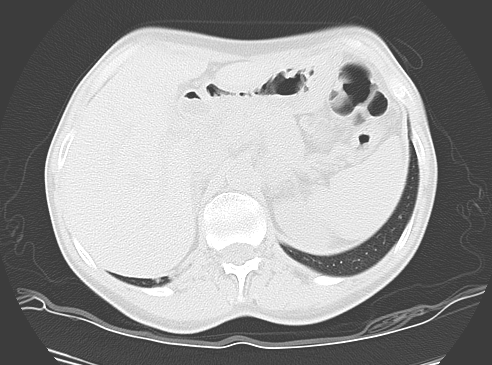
CT of the lungs, non-contrast, axial slice, lung window.
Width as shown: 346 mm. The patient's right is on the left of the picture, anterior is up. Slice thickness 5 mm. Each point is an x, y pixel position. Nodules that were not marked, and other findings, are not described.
{"findings": "A nodule is seen in the basal zone of the right lung; it measures about 5 mm on this slice.", "position": "(157, 280).", "impression": "Basal zone of the right lung: nodule, 5 mm."}